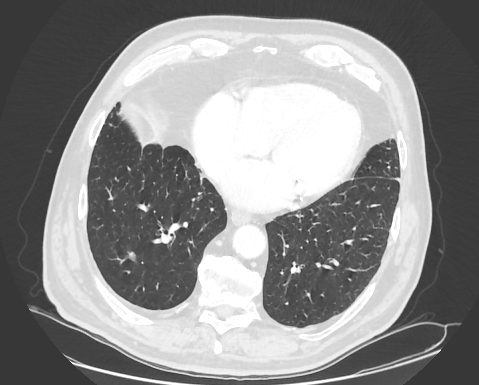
Thoracic CT, series of seven axial images, cranial to caudal, lung window.
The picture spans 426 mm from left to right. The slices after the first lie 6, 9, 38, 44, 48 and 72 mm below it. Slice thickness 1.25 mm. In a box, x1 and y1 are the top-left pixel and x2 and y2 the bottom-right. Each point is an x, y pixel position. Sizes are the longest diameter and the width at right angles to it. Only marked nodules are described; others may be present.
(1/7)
A solid nodule is seen in the right lower lung, posteriorly; it measures about 7 mm on this slice. Its bounding box is x1=129 y1=253 x2=136 y2=261.
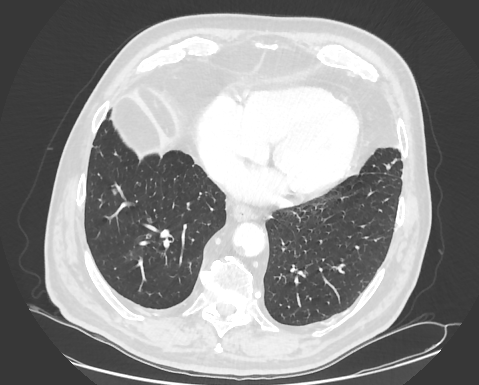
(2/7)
Two nodules are seen on this slice. (1) 6 x 4 mm nodule in the right lower zone, surrounded by aerated lung, at (149, 220). (2) Nodule, 6 x 4 mm, in the left lower lung, anterior, at (389, 166).
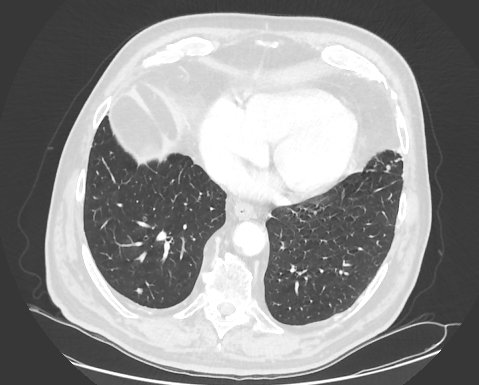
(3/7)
Two nodules are seen on this slice. (1) Nodule, 6 mm, in the lower zone of the right lung, posterior, close to the pleura, within x1=138 y1=288 x2=144 y2=294. (2) Nodule, 5 mm, in the left lower zone, anteriorly, at (388, 167).
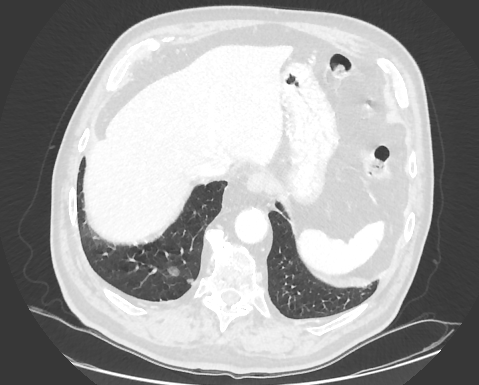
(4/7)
Two nodules are seen on this slice. (1) Nodule, 12 x 9 mm, in the right basal zone, posteriorly, away from the chest wall, within x1=167 y1=267 x2=179 y2=276. (2) Nodule, 6 mm, in the basal zone of the right lung, posterior, within x1=187 y1=279 x2=193 y2=283.
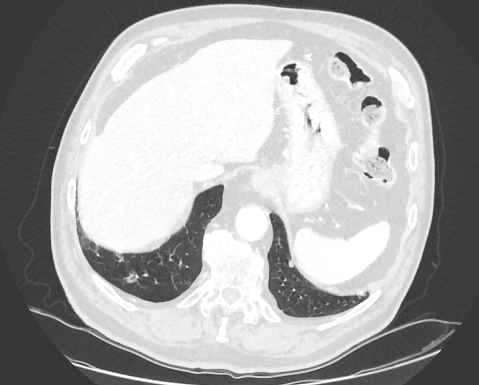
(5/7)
This slice shows two pulmonary nodules. (1) 10 x 7 mm nodule in the right basal zone, posteriorly, within x1=127 y1=275 x2=137 y2=282. (2) 8 x 5 mm nodule in the left basal lung, at (291, 265).
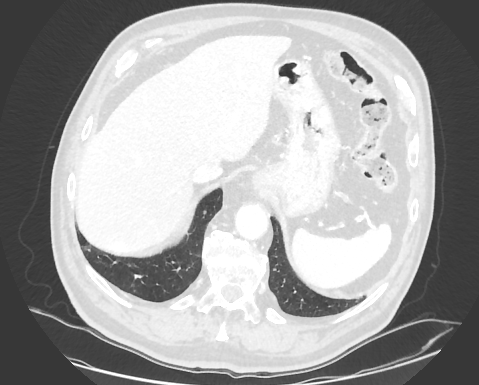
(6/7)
A nodule is seen in the right basal zone; it measures about 3 mm on this slice. It lies at (205, 212).
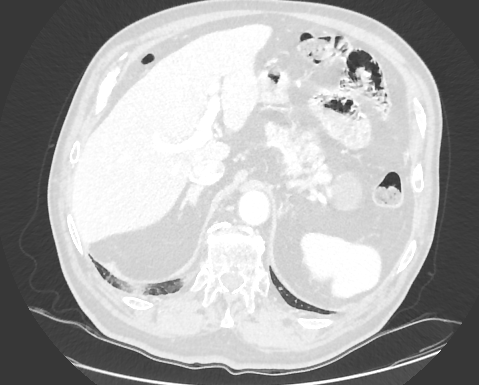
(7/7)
Nodule in the left basal lung, about 4 x 2 mm. Position: (280, 288).
Impression: Multiple pulmonary nodules in both lungs.